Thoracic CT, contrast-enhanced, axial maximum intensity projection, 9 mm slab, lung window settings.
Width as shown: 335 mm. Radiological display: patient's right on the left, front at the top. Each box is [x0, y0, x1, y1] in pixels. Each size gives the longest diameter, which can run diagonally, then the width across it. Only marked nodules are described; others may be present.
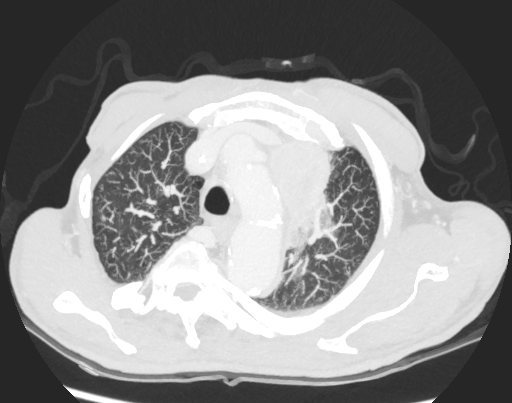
- Findings: This projection shows a solid lung mass of about 67 x 47 mm in the left lung, anteriorly.
- Position: Its bounding box is [269, 137, 328, 235].
- Impression: Solid lung mass in the left lung, 67 mm.